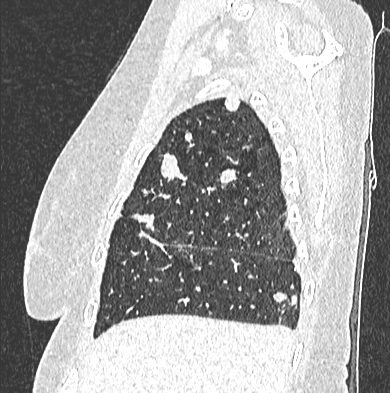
CT of the chest, sagittal reformat, lung window (level -600, width 1500 HU).
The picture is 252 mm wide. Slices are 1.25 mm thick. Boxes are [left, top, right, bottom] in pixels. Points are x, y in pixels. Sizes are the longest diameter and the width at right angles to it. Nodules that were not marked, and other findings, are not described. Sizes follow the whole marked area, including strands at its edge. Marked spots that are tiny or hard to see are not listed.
This plane shows at least six nodules. (1) 15 x 7 mm solid nodule, anterior, within [132, 214, 154, 223]. (2) 21 x 15 mm irregular nodule or cluster of touching nodules, within [161, 154, 186, 178]. (3) 6 mm nodule in the upper zone, within [185, 133, 192, 140]. (4) Nodule, 15 x 10 mm, in the mid lung, within [220, 167, 239, 183]. (5) Nodule, 11 x 9 mm, in the upper lung, within [225, 97, 239, 110]. (6) Nodule, 3 mm, in the upper lung, at (247, 148).